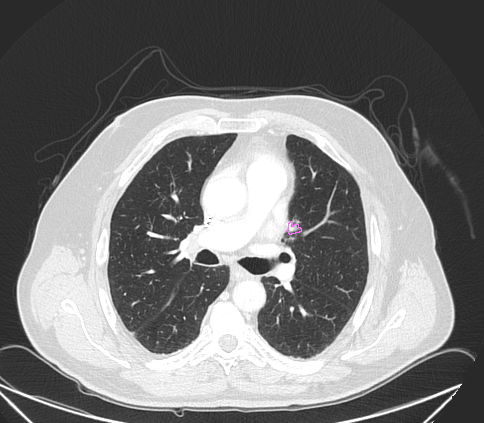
CT of the lungs, contrast-enhanced, transverse slice, lung window.
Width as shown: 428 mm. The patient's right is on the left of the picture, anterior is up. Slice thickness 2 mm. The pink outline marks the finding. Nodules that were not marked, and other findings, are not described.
FINDINGS: This slice shows a cluster of touching nodules or irregular nodule of about 12 by 10 mm in the left lung, against the mediastinum or hilum.